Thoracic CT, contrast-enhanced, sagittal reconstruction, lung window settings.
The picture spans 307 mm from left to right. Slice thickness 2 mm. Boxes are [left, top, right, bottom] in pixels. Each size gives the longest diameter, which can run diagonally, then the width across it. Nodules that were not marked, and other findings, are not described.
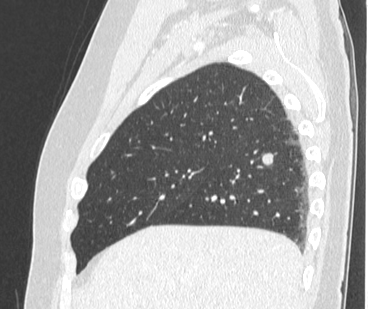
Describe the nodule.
Rounded solid nodule in the mid lung, posteriorly, about 11 by 10 mm.
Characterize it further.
It is of uniform soft-tissue density and hides the vessels within it.
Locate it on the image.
Location on the image: [263, 152, 273, 164].